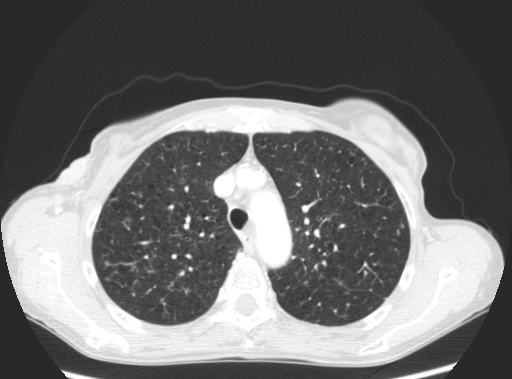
Thoracic CT, contrast-enhanced, transverse slice at the level of the upper lung zones, lung window (level -550, width 1400 HU).
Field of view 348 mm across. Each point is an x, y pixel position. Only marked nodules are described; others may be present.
Description: There are four pulmonary nodules on this slice. (1) Lung nodule, 4 mm, in the right upper lung, at (106, 262). (2) 4 mm lung nodule in the right upper lung, posterior, at (134, 293). (3) Lung nodule, 3 mm, in the upper zone of the left lung, anteriorly, subpleural, at (330, 148). (4) Lung nodule, 5 mm, in the left upper lung, close to the pleura, at (402, 226).
Summary: Multiple pulmonary nodules in both lungs, up to 5 mm here.